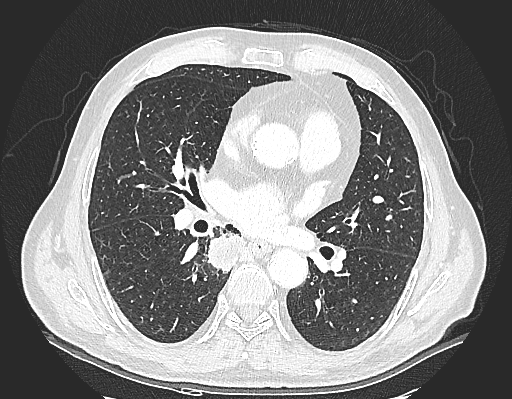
Thoracic CT with intravenous contrast, axial image, lung window settings.
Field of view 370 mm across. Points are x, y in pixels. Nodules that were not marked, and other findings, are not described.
This slice shows a solid lung mass of about 30 x 27 mm in the right mid lung, abutting the mediastinal or hilar structures. It is of uniform soft-tissue density and hides the vessels within it. Position: (223, 253).